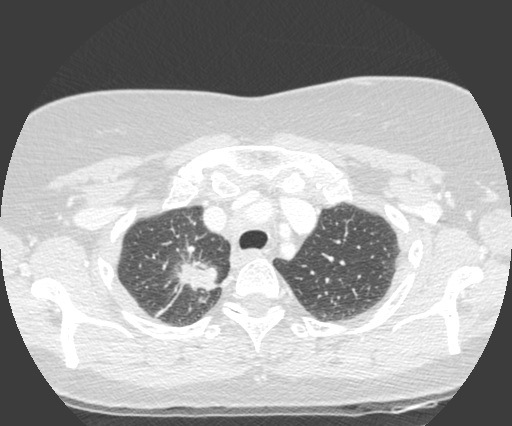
Chest CT, contrast-enhanced, axial image, lung window settings.
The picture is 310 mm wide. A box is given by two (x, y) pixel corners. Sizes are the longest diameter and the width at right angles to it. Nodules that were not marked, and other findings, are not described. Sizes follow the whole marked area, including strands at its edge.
There is a solid lung mass in the apical zone of the right lung, measuring about 2.5 x 1.7 cm. Position: (178, 262)-(216, 290).